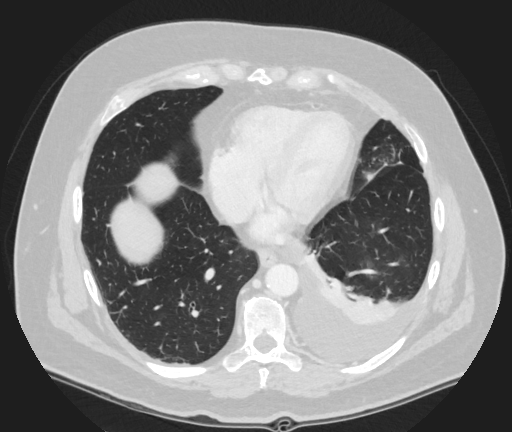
Chest CT with intravenous contrast, an overview slice, then enlarged views.
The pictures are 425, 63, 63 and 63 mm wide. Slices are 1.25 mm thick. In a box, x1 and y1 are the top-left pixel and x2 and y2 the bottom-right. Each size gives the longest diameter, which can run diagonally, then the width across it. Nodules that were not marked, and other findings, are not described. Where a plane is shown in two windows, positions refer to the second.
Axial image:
A solid nodule is seen in the basal zone of the left lung, surrounded by aerated lung; it measures about 8 mm on this slice. It lies within x1=366 y1=173 x2=374 y2=181.
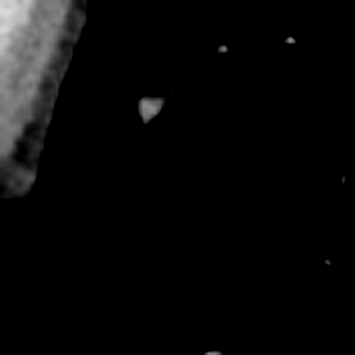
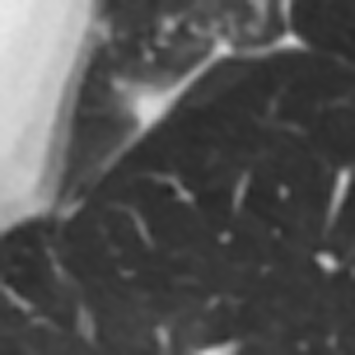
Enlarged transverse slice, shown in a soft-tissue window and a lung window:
This slice shows a solid nodule of about 8 mm in the lung, surrounded by aerated lung. It lies within x1=131 y1=89 x2=172 y2=130.
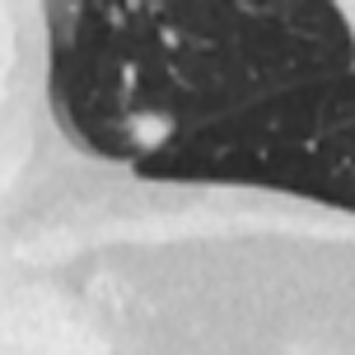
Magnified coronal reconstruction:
This plane shows a solid nodule of about 7 mm in the lung. Location on the image: x1=132 y1=118 x2=171 y2=151.
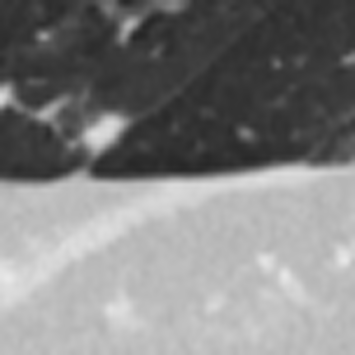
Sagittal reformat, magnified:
There is a solid nodule in the lung, measuring about 9 x 5 mm. It lies within x1=85 y1=118 x2=129 y2=151.
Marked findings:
Solid nodule in the basal zone of the left lung. It has a volume of about 190 mm³ and a craniocaudal extent of 6 mm.